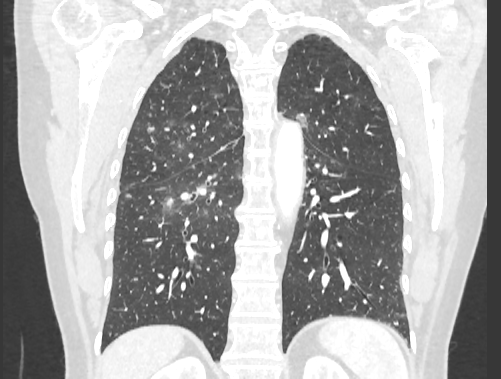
Thoracic CT, contrast-enhanced, coronal reformat, lung window settings.
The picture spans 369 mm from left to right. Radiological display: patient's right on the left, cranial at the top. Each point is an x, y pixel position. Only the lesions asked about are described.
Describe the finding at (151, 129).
Lung nodule in the right upper zone, about 4 mm.